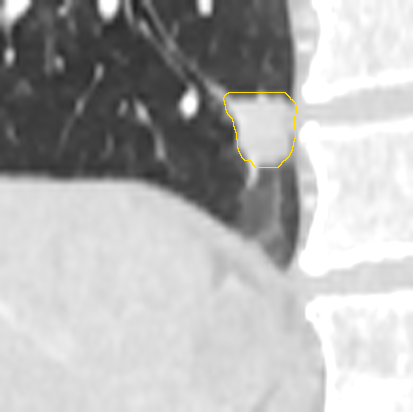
Thoracic CT, targeted coronal reformat, lung window (level -450, width 1500 HU).
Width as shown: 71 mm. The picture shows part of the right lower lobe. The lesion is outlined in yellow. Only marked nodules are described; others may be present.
Solid nodule in the right lower lobe, about 15 by 12 mm. It is of uniform soft-tissue density and hides the vessels within it.